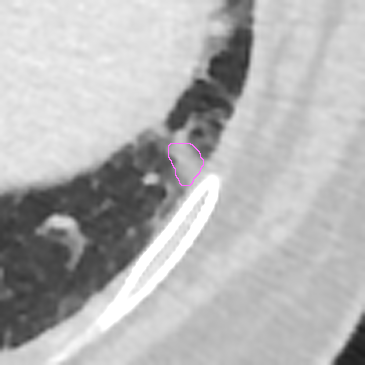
CT of the chest, targeted transverse slice, lung window.
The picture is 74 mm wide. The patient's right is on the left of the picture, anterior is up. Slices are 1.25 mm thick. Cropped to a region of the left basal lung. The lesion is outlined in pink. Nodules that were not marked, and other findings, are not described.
There is a solid nodule in the basal zone of the left lung, measuring about 0.9 x 0.6 cm.